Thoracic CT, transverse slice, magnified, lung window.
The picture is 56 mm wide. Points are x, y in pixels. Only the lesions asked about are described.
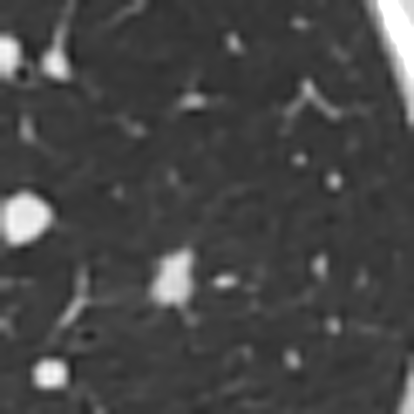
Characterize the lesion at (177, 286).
Solid nodule in the lung, away from the chest wall, about 9 by 6 mm.